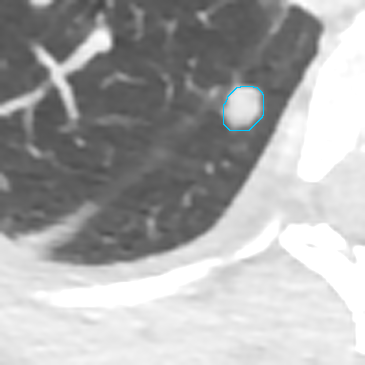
Thoracic CT, magnified transverse slice, lung window (level -600, width 1600 HU).
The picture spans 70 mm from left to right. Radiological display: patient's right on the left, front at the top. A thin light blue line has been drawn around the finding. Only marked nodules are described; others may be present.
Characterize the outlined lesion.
This slice shows a solid nodule of about 9 by 7 mm in the lung.